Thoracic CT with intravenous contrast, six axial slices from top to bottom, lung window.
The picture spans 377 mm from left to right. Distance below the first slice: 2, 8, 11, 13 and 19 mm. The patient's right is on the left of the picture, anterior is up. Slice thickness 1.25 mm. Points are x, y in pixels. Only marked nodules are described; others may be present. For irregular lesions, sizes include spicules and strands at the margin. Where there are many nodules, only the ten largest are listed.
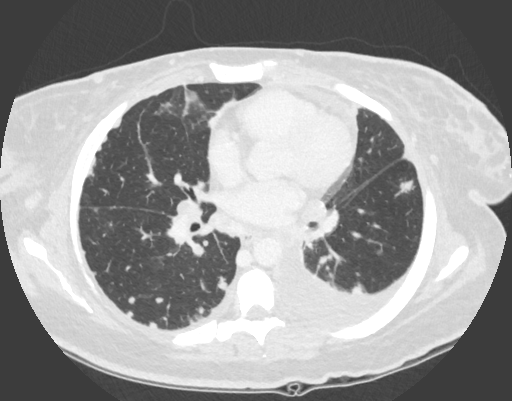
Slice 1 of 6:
There are ten pulmonary nodules on this slice. (1) Nodule, 0.6 x 0.5 cm, in the right lung, posterior, in contact with the chest wall pleura, at (129, 314). (2) 0.6 x 0.4 cm nodule in the right lung, posteriorly, close to the pleura, at (131, 300). (3) Nodule, 0.6 x 0.3 cm, in the right lung, posteriorly, at (153, 324). (4) Nodule, 0.6 x 0.5 cm, in the right lung, posterior, away from the chest wall, at (159, 300). (5) 0.7 x 0.5 cm nodule in the right lung, posterior, at (197, 317). (6) 0.5 x 0.4 cm nodule in the right lung, posterior, at (201, 309). (7) 0.6 x 0.5 cm nodule in the right lung, at (205, 243). (8) Nodule, 1.2 x 0.7 cm, in the right lung, posterior, at (222, 284). (9) 1.0 x 0.9 cm nodule in the left lung, posteriorly, at (358, 289). (10) 1.3 x 0.9 cm nodule in the left lung, at (406, 186).
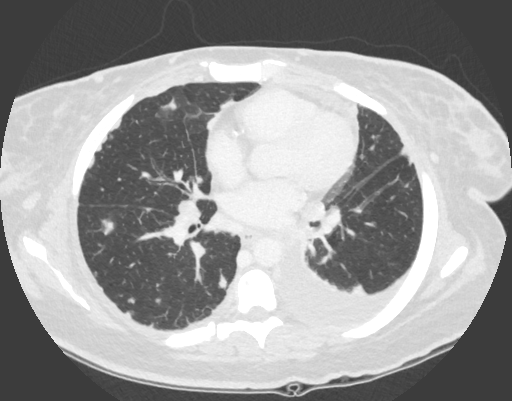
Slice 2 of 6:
There are eight pulmonary nodules on this slice. (1) 1.2 x 0.8 cm nodule in the right lung, at (108, 226). (2) Nodule, 0.6 x 0.5 cm, in the right lung, posterior, against the costal pleura, at (129, 314). (3) 0.6 x 0.5 cm nodule in the right lung, posteriorly, close to the pleura, at (132, 301). (4) Nodule, 0.4 x 0.4 cm, in the right lung, posteriorly, at (151, 326). (5) Nodule, 0.7 x 0.5 cm, in the right lung, posterior, away from the chest wall, at (158, 300). (6) Nodule, 0.9 x 0.8 cm, in the right lung, anterior, subpleural, at (172, 105). (7) 1.3 x 0.9 cm nodule in the right lung, posteriorly, at (223, 283). (8) Nodule, 1.4 x 0.8 cm, in the left lung, posterior, at (360, 290).
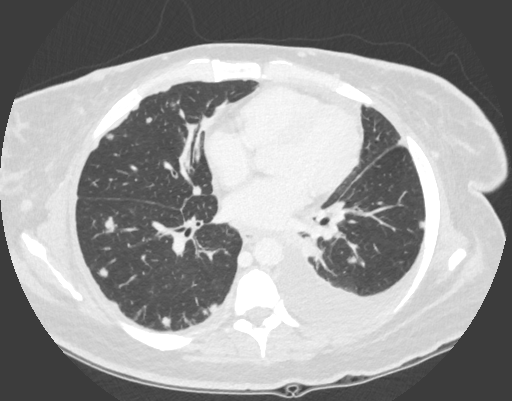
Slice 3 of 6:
This slice shows at least nine nodules. (1) 0.7 x 0.5 cm nodule in the right lung, posterior, at (103, 272). (2) 0.7 x 0.5 cm nodule in the right lung, anteriorly, at (110, 136). (3) 1.5 x 0.7 cm nodule in the right lung, at (109, 224). (4) Nodule, 0.6 x 0.4 cm, in the right lung, anterior, at (150, 119). (5) Nodule, 1.0 x 0.7 cm, in the right lung, posteriorly, at (166, 321). (6) 1.0 x 0.8 cm nodule in the right lung, at (197, 191). (7) Irregular nodule or cluster of touching nodules, 1.6 x 0.6 cm, in the lower zone of the right lung, posteriorly, at (213, 307). (8) Nodule, 1.0 x 0.6 cm, in the left lower lung, posteriorly, at (352, 259). (9) 0.6 x 0.5 cm nodule in the lower zone of the left lung, at (421, 223).
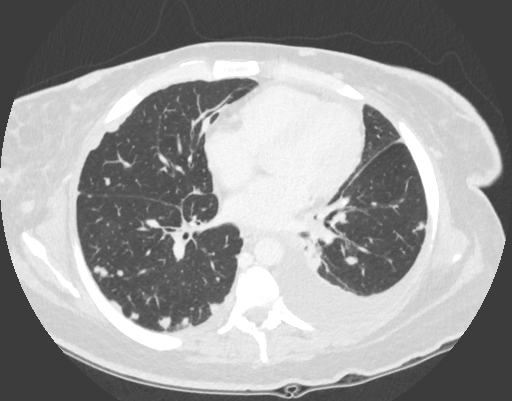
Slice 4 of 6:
This slice shows 12 pulmonary nodules. (1) Nodule, 1.3 x 0.8 cm, in the right lung, posteriorly, at (98, 269). (2) Nodule, 0.8 x 0.4 cm, in the right lung, away from the chest wall, at (108, 181). (3) 0.6 x 0.5 cm nodule in the right lung, posterior, surrounded by aerated lung, at (120, 272). (4) 0.7 x 0.7 cm nodule in the right lung, posteriorly, at (135, 317). (5) 1.2 x 1.0 cm nodule in the right lung, posterior, in contact with the chest wall pleura, at (165, 323). (6) 1.3 x 0.9 cm nodule in the right lung, posterior, abutting the pleura, at (186, 323). (7) Nodule, 0.7 x 0.4 cm, in the right lung, at (198, 191). (8) Nodule, 1.1 x 0.8 cm, in the right lower zone, posteriorly, at (215, 308). (9) Nodule, 1.1 x 0.7 cm, in the lower zone of the left lung, posteriorly, surrounded by aerated lung, at (351, 261). (10) 1.3 x 0.6 cm nodule in the left lower lung, against the costal pleura, at (420, 227).
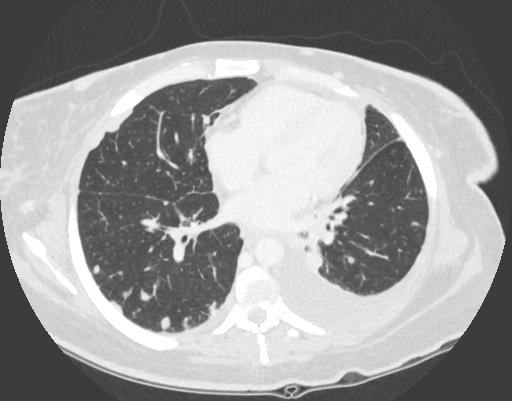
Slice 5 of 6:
At least ten nodules are seen on this slice. (1) Nodule, 0.8 x 0.5 cm, in the right lung, posterior, at (97, 268). (2) Nodule, 1.1 x 0.5 cm, in the right lung, posteriorly, at (115, 304). (3) Nodule, 1.0 x 0.5 cm, in the right lower lung, posteriorly, peripheral, at (127, 293). (4) Cluster of touching nodules or irregular nodule, 0.7 x 0.3 cm, in the right lung, posterior, at (138, 310). (5) Nodule, 1.0 x 0.6 cm, in the lower zone of the right lung, posterior, surrounded by aerated lung, at (143, 295). (6) Nodule, 1.1 x 0.8 cm, in the right lung, posterior, in contact with the chest wall pleura, at (166, 322). (7) Nodule, 0.9 x 0.6 cm, in the right lung, posterior, at (185, 321). (8) Nodule, 0.8 x 0.6 cm, in the right lower lung, anterior, at (207, 120). (9) 0.9 x 0.7 cm nodule in the right lower zone, posteriorly, at (213, 308). (10) Nodule, 0.6 x 0.4 cm, in the left lower zone, posteriorly, at (351, 261).
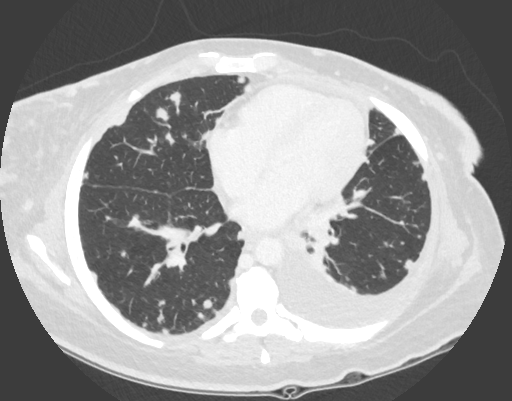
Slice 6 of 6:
This slice shows many nodules. (1) Irregular nodule or cluster of touching nodules, 0.6 x 0.5 cm, in the right lung, posterior, at (160, 318). (2) Nodule, 0.7 x 0.4 cm, in the right lower zone, posteriorly, at (163, 302). (3) 1.4 x 1.1 cm nodule in the right lower zone, anteriorly, at (163, 114). (4) Irregular nodule or cluster of touching nodules, 1.4 x 0.6 cm, in the right lower lung, anteriorly, at (172, 144). (5) Nodule, 1.2 x 1.0 cm, in the lower zone of the right lung, anteriorly, at (176, 97). (6) 0.6 x 0.5 cm nodule in the right lower zone, posterior, at (200, 316). (7) Nodule, 1.1 x 0.8 cm, in the lower zone of the right lung, posteriorly, at (207, 302). (8) 0.8 x 0.5 cm nodule, at (241, 236). (9) 0.7 x 0.6 cm nodule, anteriorly, at (241, 78). (10) Nodule, 1.2 x 1.0 cm, in the left lower zone, posterior, against the costal pleura, at (409, 263).
Summary: These slices show multiple nodules in both lungs.